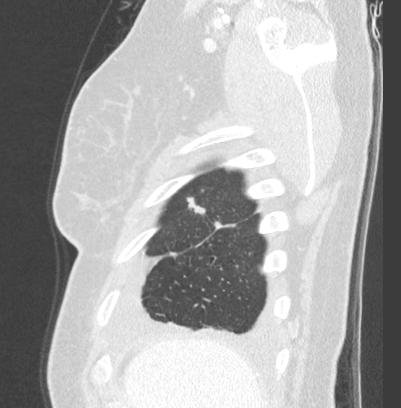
Thoracic CT with intravenous contrast, sagittal reformatted image, lung window.
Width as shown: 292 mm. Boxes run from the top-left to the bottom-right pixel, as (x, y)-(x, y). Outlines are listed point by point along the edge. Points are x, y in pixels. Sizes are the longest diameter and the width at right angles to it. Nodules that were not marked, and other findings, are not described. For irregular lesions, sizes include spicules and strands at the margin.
At least two nodules are seen on this plane. (1) 1.7 x 0.8 cm irregular nodule or cluster of touching nodules, outline (187, 198) (188, 206) (192, 206) (195, 212) (205, 213) (205, 210) (202, 207) (197, 206) (195, 204) (194, 198). (2) Nodule, 0.7 x 0.5 cm, in the lower lung, within (215, 221)-(222, 227).